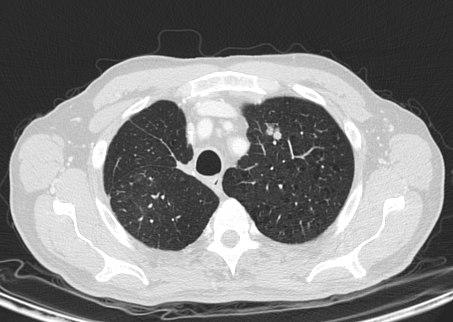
CT of the lungs with intravenous contrast, axial slice through the upper lungs, lung window.
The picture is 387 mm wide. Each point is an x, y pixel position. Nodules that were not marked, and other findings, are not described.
- Findings: There is a solid lung nodule in the left upper lung, anteriorly, measuring about 16 x 11 mm.
- Position: (276, 133).